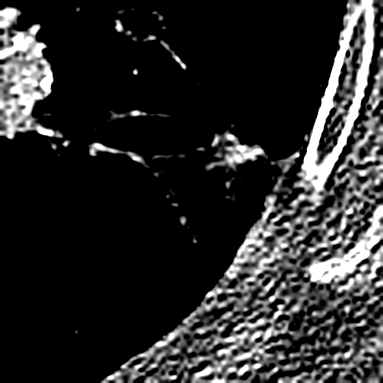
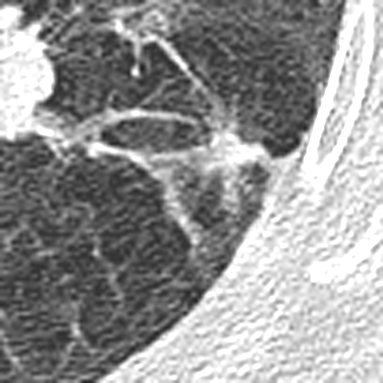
Thoracic CT, magnified transverse slice, shown in a soft-tissue window and a lung window.
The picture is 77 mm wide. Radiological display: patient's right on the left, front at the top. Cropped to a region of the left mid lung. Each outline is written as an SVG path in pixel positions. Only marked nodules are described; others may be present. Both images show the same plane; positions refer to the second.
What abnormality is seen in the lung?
Solid nodule in the left mid zone, subpleural, about 1.4 x 1.3 cm.
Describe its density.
It lies about 2 mm from the chest wall pleura.
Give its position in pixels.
Its edge follows M220 124L196 147L195 161L204 175L219 176L232 187L264 161L266 151L234 128Z.